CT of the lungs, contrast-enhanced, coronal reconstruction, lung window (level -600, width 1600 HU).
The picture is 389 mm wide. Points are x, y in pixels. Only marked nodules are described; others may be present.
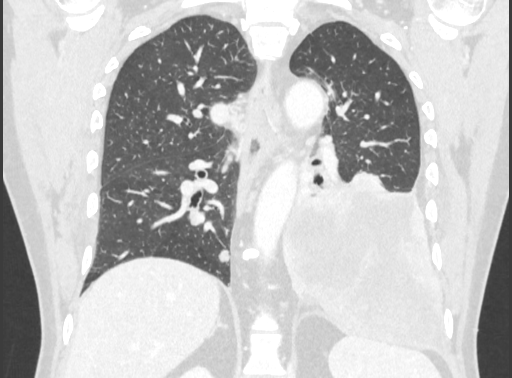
There is a solid mass in the left lung, measuring about 15.4 x 11.7 cm. It lies at (356, 250).